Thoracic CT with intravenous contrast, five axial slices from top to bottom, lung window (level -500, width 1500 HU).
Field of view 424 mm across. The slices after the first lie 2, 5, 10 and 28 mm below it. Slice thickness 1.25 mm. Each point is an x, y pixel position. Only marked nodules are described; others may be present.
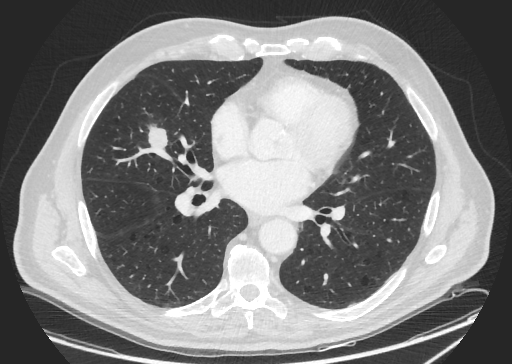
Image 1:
There is a solid nodule in the right lung, surrounded by aerated lung, measuring about 23 x 19 mm. It is dense throughout, with no ground-glass part. It lies at (157, 137).
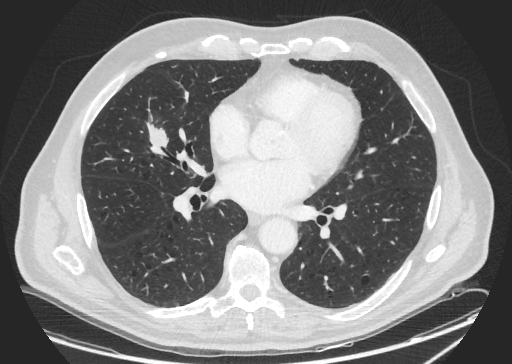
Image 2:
It measures about 27 x 16 mm on this slice. It lies at (158, 138).
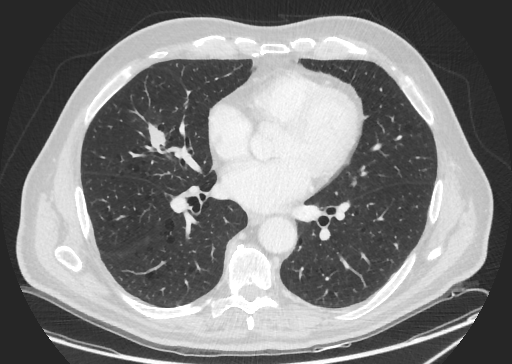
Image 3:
It measures about 24 x 14 mm on this slice. Location on the image: (158, 138).
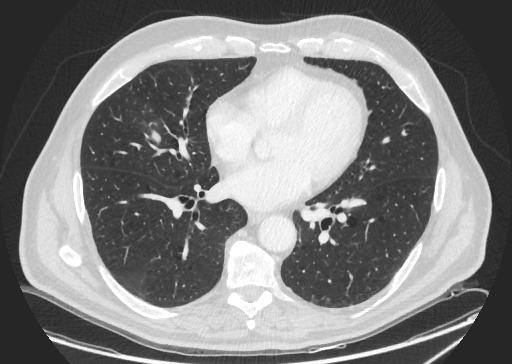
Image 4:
At this level it is about 13 x 7 mm. It is larger on the slices above. Position: (155, 135).
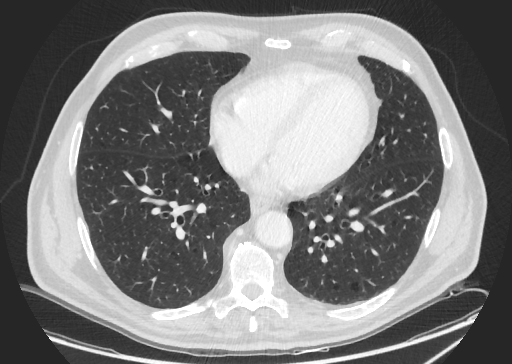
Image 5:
No nodule is marked on this slice.
IMPRESSION: Solid nodule in the right lung, up to 27 mm on these images.